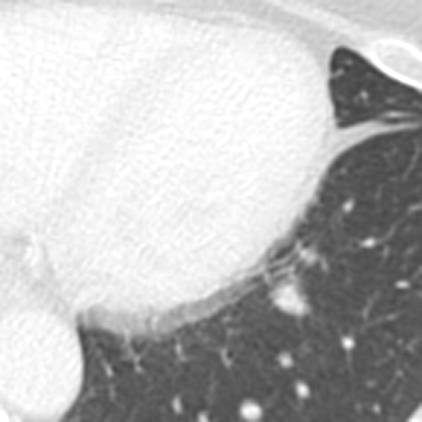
Chest CT, targeted axial image, lung window.
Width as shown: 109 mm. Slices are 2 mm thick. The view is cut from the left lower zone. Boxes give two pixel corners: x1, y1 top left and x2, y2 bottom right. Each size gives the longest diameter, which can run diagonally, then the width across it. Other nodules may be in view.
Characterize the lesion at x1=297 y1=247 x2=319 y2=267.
Solid lung nodule in the left lower lung, about 7 by 4 mm.
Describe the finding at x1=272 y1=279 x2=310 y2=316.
Solid lung nodule in the left lower zone, about 11 by 10 mm.